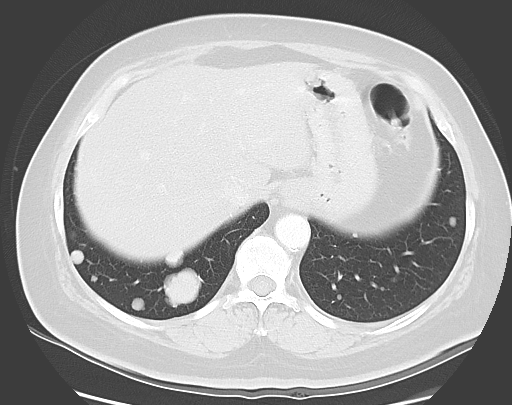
CT of the chest, axial slice, lung window.
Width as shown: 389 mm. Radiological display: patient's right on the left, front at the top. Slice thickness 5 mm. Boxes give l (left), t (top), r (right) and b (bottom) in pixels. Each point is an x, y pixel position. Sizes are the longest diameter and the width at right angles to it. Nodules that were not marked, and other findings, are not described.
This slice shows eight pulmonary lesions. (1) Nodule, 1.2 x 1.1 cm, in the lower zone of the right lung, against the costal pleura, within l=71, t=250, r=84, b=264. (2) Nodule, 0.5 x 0.4 cm, in the right lower lung, posterior, close to the pleura, at (94, 279). (3) 1.1 x 1.1 cm nodule in the right lower zone, posteriorly, close to the pleura, within l=131, t=298, r=144, b=311. (4) Nodule, 1.4 x 1.2 cm, in the lower zone of the right lung, within l=166, t=252, r=182, b=268. (5) 3.2 x 2.9 cm solid mass in the right lower lobe, posteriorly, close to the pleura, within l=164, t=269, r=200, b=306. (6) Nodule, 0.4 x 0.3 cm, in the left lower zone, posterior, at (338, 296). (7) 0.4 x 0.4 cm nodule in the left lower zone, posteriorly, away from the chest wall, at (382, 289). (8) Nodule, 0.9 x 0.8 cm, in the lower zone of the left lung, close to the pleura, within l=449, t=217, r=457, b=227.